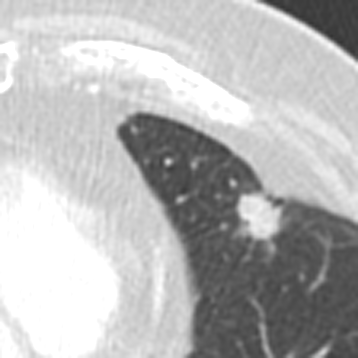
Chest CT, five enlarged axial slices from top to bottom, lung window (level -600, width 1600 HU).
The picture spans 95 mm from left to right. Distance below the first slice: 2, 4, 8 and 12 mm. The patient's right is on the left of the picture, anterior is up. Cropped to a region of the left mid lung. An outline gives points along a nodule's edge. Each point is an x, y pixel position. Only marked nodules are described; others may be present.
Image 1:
There is a solid nodule in the left mid lung, measuring about 1.2 x 0.9 cm. Its outline runs through (245, 198) (240, 209) (250, 229) (256, 235) (267, 235) (274, 227) (277, 212) (270, 211) (259, 198).
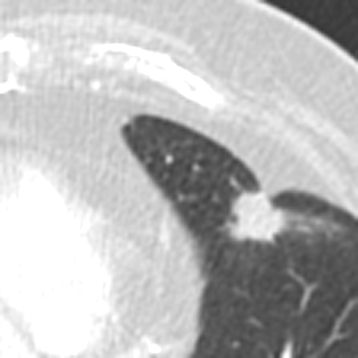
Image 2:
At this level it is about 1.4 x 1.3 cm. Its outline runs through (263, 192) (244, 195) (240, 199) (238, 235) (268, 239) (280, 225) (280, 212) (268, 206).
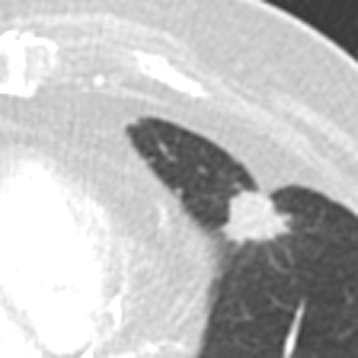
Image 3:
It measures about 1.5 x 1.4 cm on this slice. It is dense throughout, with no ground-glass part. Its edge follows (234, 199) (227, 225) (234, 238) (267, 236) (283, 228) (283, 218) (271, 212) (271, 204) (263, 195) (243, 193).
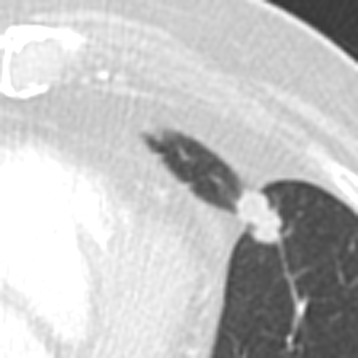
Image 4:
About 1.5 x 0.9 cm here. Its outline runs through (244, 192) (237, 202) (238, 217) (244, 222) (251, 220) (258, 228) (259, 238) (275, 239) (278, 219) (257, 192).
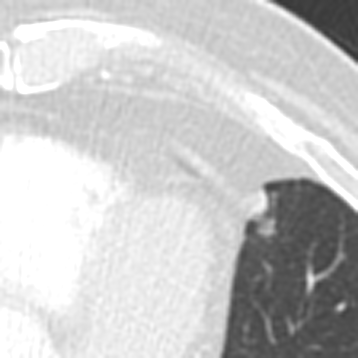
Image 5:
At this level it is about 0.7 x 0.6 cm. This slice passes near its lower edge. Outline: (263, 192) (246, 197) (251, 213) (264, 206).
Conclusion: Solid nodule in the left mid lung. It measures 1.5 x 1.4 cm on its widest slice and 14 mm from top to bottom, volume about 1.3 mL.